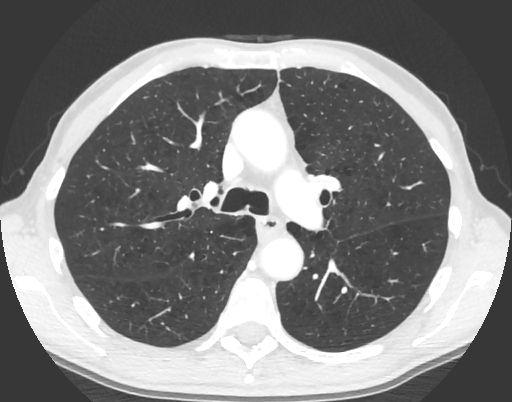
Chest CT with intravenous contrast, series of five axial images, cranial to caudal, lung window (level -600, width 1500 HU).
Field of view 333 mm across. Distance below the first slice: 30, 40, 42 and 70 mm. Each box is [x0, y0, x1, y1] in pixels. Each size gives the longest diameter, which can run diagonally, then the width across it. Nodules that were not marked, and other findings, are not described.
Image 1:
No nodule is recorded at this level.
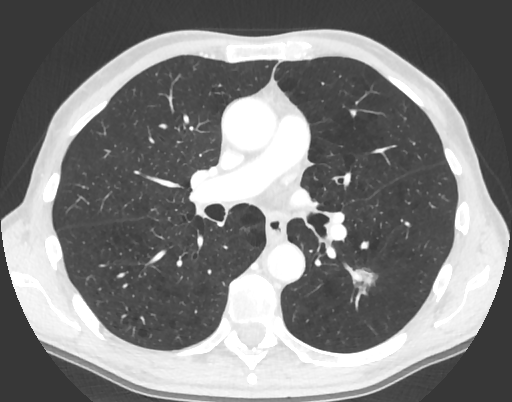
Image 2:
There is a solid nodule in the left mid zone, posterior, measuring about 16 by 11 mm. Position: [354, 269, 378, 285].
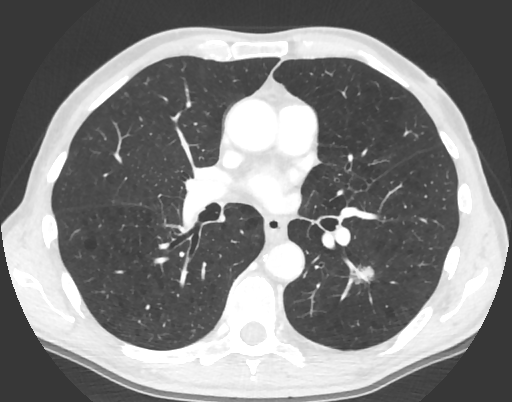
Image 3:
The nodule measures about 16 by 14 mm here. It lies within [350, 263, 374, 284].
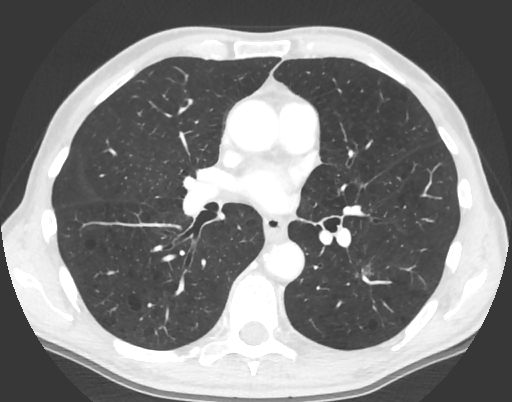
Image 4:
The nodule measures about 6 by 4 mm here. This slice passes near its lower edge. Position: [362, 270, 372, 275].
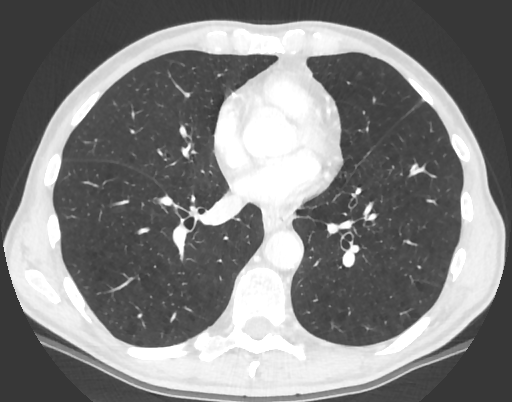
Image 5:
No nodule is marked on this slice.
IMPRESSION: Solid nodule in the mid zone of the left lung, up to 16 mm on these images.